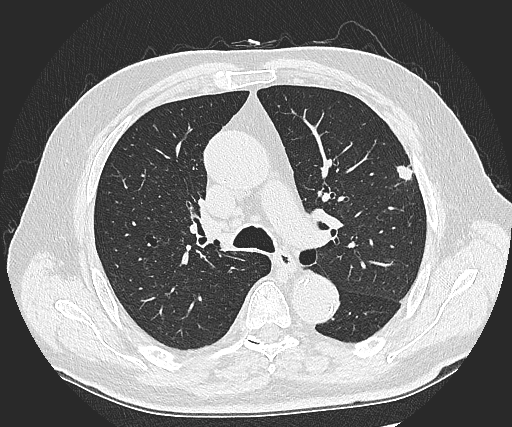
Chest CT, axial slice, lung window settings.
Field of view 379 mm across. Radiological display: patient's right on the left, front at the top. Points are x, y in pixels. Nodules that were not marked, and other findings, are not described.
Description: Solid pulmonary nodule in the left lung, about 13 by 11 mm. Position: (405, 173).